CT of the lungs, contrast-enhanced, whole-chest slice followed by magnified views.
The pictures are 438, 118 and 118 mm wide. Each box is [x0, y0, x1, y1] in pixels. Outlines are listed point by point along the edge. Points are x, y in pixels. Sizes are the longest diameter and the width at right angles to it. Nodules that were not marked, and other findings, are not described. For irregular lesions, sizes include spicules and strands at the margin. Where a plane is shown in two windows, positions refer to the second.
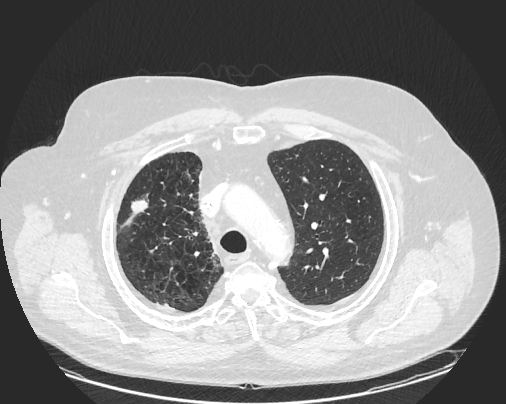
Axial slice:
There is a lobulated or irregular solid nodule in the upper zone of the right lung, close to the pleura, measuring about 2.8 x 1.3 cm. Its edge follows 145,201 136,200 132,202 132,210 134,211 131,213 126,220 125,225 137,213 141,211 142,209 145,209 147,207 147,203.
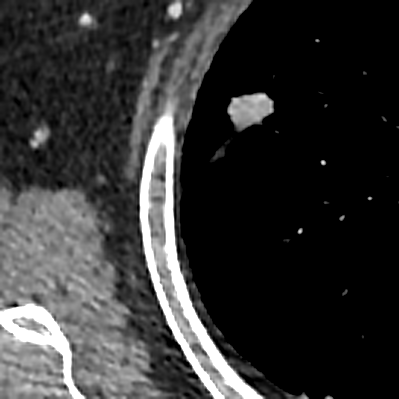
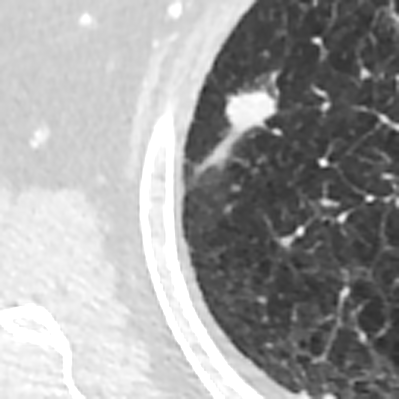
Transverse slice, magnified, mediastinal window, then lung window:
It measures about 2.8 x 1.3 cm on this slice. It is dense throughout, with no ground-glass part. On the soft-tissue window it remains visible, about 50 HU. It lies about 7 mm from the chest wall pleura. Its outline runs through 268,94 242,91 229,98 229,121 233,125 208,158 209,166 241,134 260,119 268,119 274,113 275,102.
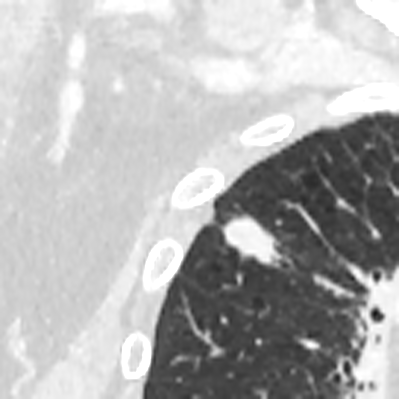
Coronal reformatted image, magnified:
About 2.0 x 1.1 cm here. Position: [225, 216, 281, 262].
Conclusion: Solid nodule in the right upper zone. It is 2.8 x 1.3 cm at its widest and spans 16 mm craniocaudally.